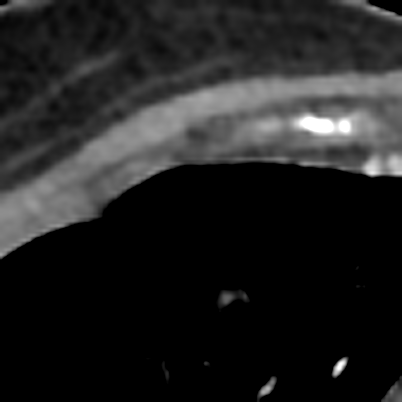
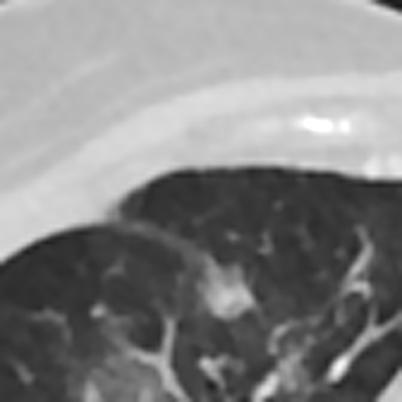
CT of the lungs, magnified axial image, shown in a soft-tissue window and a lung window.
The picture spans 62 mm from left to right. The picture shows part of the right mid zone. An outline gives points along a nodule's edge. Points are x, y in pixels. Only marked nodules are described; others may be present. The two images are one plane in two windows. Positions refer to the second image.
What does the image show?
This slice shows an oval part-solid lung nodule of about 1.0 x 0.7 cm in the right mid lung.
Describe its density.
A solid component lies within ground-glass opacity.
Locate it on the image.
Outline: 212,264 203,287 211,313 225,320 243,318 257,299 242,269.